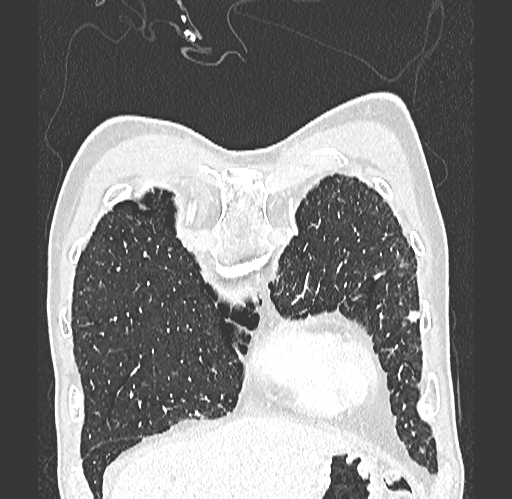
Thoracic CT, contrast-enhanced, coronal reformatted image, lung window.
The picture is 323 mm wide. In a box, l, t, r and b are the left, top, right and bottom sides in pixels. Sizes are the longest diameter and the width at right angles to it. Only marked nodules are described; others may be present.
There is a round solid lung nodule in the left lung, measuring about 0.9 x 0.8 cm. It is of uniform soft-tissue density and hides the vessels within it. Its bounding box is l=409, t=311, r=418, b=322.